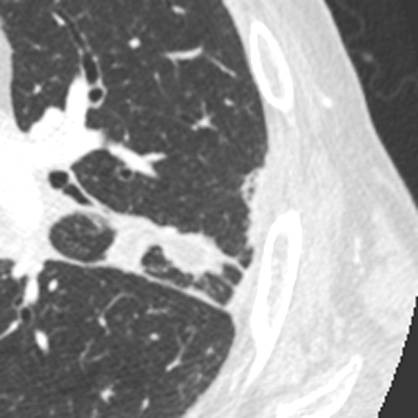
CT of the lungs, magnified transverse slice, lung window (level -600, width 1500 HU).
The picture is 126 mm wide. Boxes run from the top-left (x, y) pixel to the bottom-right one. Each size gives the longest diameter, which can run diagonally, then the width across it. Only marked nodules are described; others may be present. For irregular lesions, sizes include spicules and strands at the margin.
Description: Solid mass in the lung, about 3.9 x 1.8 cm. Position: (106, 213) to (230, 273).